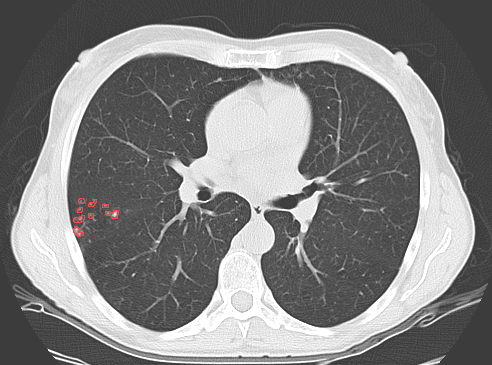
CT of the chest, axial image through the mid lungs, lung window (level -600, width 1600 HU).
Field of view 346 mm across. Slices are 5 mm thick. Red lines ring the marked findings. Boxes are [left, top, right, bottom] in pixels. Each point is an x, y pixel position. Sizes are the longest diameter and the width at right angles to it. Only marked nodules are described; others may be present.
At least eight nodules are seen on this slice. (1) Cluster of touching nodules or irregular nodule, 7 by 3 mm, in the right mid lung, abutting the pleura, within [74, 227, 82, 235]. (2) 7 by 4 mm cluster of touching nodules or irregular nodule in the mid zone of the right lung, close to the pleura, within [74, 216, 83, 221]. (3) Nodule, 4 by 2 mm, in the right mid zone, close to the pleura, at (80, 209). (4) Nodule, 3 mm, in the right mid zone, subpleural, at (81, 200). (5) 3 mm nodule in the right mid zone, at (90, 215). (6) 3 mm cluster of touching nodules or irregular nodule in the right mid zone, within [89, 200, 95, 205]. (7) 3 mm nodule in the right mid lung, away from the chest wall, at (103, 205). (8) Cluster of touching nodules or irregular nodule, 8 by 5 mm, in the mid zone of the right lung, away from the chest wall, within [106, 211, 117, 217].